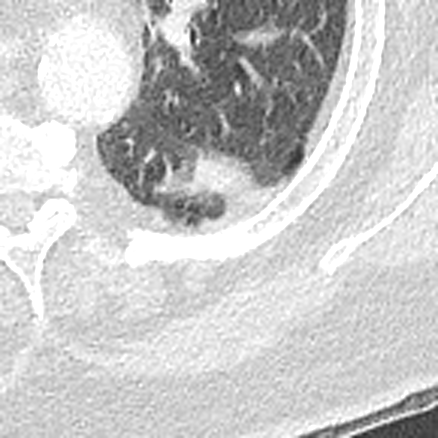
CT of the lungs, series of seven magnified axial images, cranial to caudal, lung window settings.
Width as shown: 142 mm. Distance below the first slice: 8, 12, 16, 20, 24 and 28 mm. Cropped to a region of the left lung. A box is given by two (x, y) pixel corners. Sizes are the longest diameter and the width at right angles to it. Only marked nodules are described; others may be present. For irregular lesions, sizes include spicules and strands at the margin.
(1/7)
There is a lobulated or irregular solid mass in the left lung, measuring about 3.7 x 2.6 cm. It is of uniform soft-tissue density and hides the vessels within it. Position: (163, 148)-(276, 229).
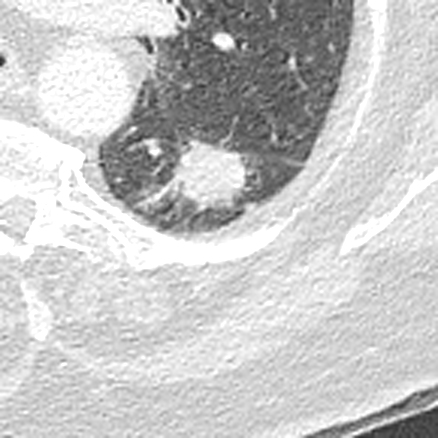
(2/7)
Solid mass in the left lung, about 3.0 x 2.4 cm. Position: (158, 142)-(247, 210).
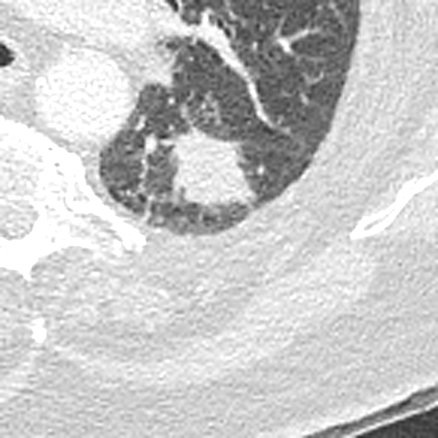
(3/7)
This slice shows a solid mass of about 3.3 x 2.7 cm in the left lung. It lies within (169, 130)-(256, 207).
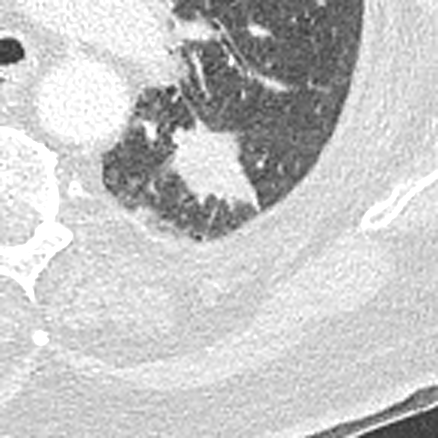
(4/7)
This slice shows a solid mass of about 3.8 x 2.5 cm in the left lung. It lies within (172, 118)-(259, 210).
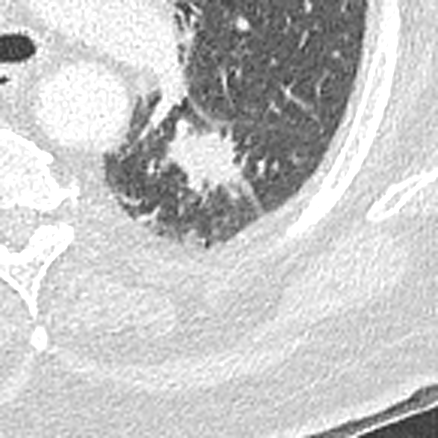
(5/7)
A solid mass is seen in the left lung; it measures about 2.9 x 2.2 cm on this slice. Position: (166, 124)-(244, 195).
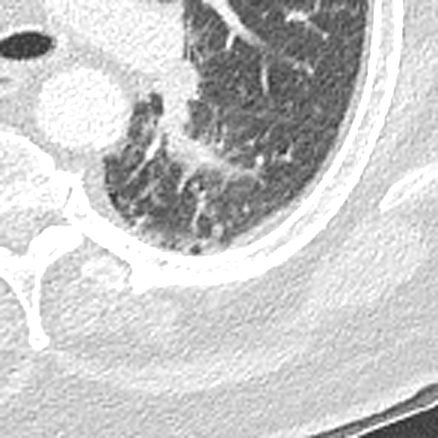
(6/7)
Solid mass in the left lung, about 3.3 x 2.1 cm. It lies within (160, 109)-(250, 180).
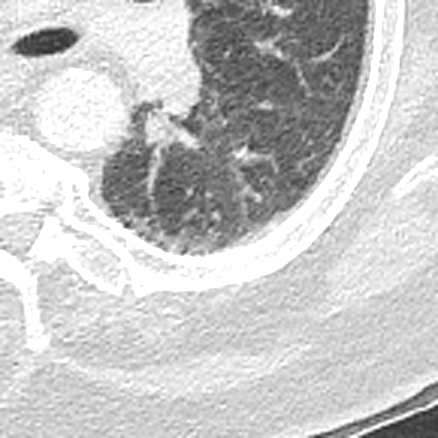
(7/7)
There is a solid mass in the left lung, measuring about 1.0 x 0.8 cm. Its bounding box is (148, 116)-(171, 144).
Impression: Solid mass in the left lung, up to 3.8 cm on these images.